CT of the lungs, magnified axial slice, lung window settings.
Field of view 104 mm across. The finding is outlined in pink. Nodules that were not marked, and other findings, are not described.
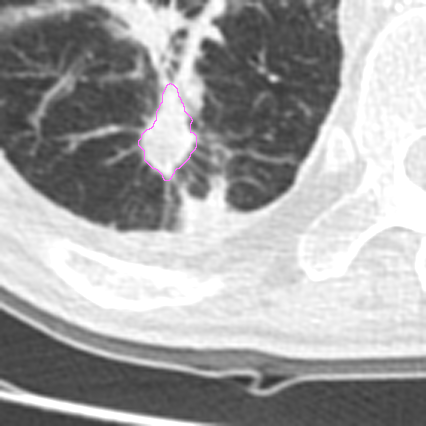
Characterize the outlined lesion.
There is a solid nodule in the lung, measuring about 23 x 13 mm.